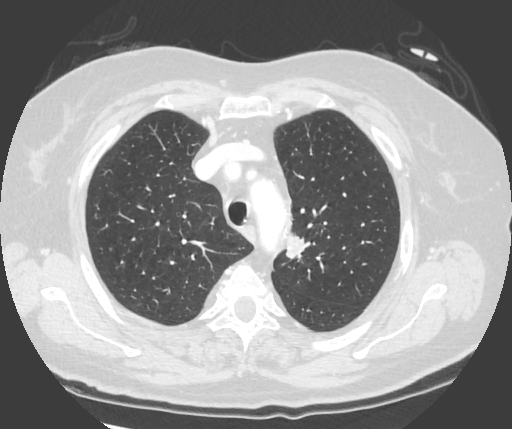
CT of the lungs with intravenous contrast, axial slice at the level of the upper lung zones, lung window settings.
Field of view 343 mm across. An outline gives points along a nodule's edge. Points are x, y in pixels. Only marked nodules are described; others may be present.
Description: This slice shows a solid pulmonary nodule of about 1.8 x 1.7 cm in the left upper zone. Its outline runs through 291,235 288,237 287,240 287,255 291,259 295,258 297,255 300,258 300,253 308,247 310,243 304,244 303,239 300,240 298,237.